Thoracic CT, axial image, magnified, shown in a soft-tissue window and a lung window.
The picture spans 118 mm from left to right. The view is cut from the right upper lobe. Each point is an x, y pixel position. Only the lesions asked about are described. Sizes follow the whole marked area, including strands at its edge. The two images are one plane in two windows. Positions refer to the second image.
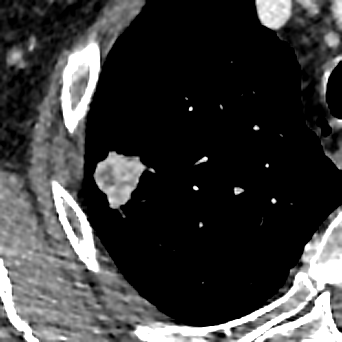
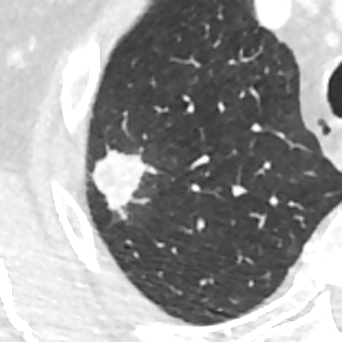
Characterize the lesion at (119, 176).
Lobulated or irregular solid nodule in the right upper lobe, about 26 x 22 mm. It is of uniform soft-tissue density and hides the vessels within it. It is of soft-tissue attenuation, about 80 HU.